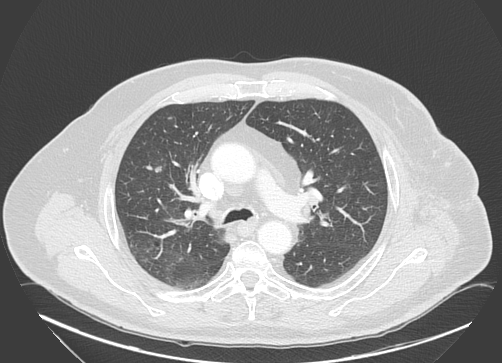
CT of the lungs, contrast-enhanced, transverse slice, lung window settings.
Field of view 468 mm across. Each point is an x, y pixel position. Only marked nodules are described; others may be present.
Description: Lung nodule in the right lung, about 6 x 3 mm. It lies at (159, 169).